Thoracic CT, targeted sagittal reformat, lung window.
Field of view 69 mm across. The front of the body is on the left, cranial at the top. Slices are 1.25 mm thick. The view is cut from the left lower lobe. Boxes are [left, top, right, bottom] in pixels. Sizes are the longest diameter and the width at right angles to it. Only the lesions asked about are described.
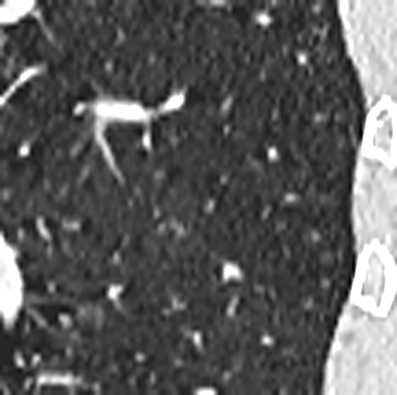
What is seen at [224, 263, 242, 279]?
Lung nodule in the left lower lobe, about 4 mm.